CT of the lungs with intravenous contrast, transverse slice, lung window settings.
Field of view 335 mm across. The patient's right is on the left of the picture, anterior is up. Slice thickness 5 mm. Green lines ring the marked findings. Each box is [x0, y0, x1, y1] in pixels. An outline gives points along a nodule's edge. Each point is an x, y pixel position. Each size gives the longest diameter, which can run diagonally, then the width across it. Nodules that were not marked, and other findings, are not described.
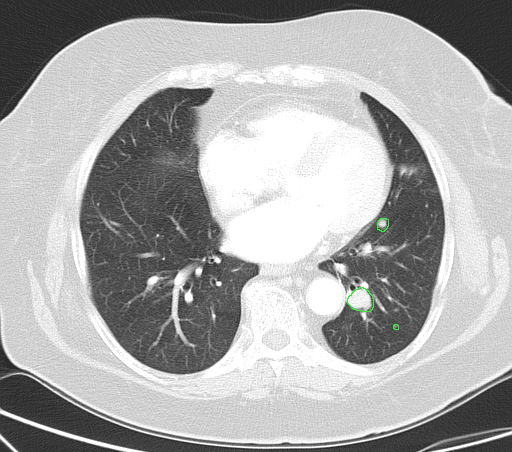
Description: There are three pulmonary nodules on this slice. (1) Solid lung nodule, 1.7 x 1.4 cm, in the left lower lobe, posterior, outline 356,290 349,297 348,302 354,308 369,310 372,306 371,296 367,291 362,288. (2) Lung nodule, 0.8 x 0.7 cm, in the lower zone of the left lung, within [378, 219, 387, 230]. (3) 0.3 x 0.2 cm lung nodule in the left lower zone, posteriorly, at (396, 327).
Conclusion: Three pulmonary nodules in the left lung, the largest 1.7 cm on this slice.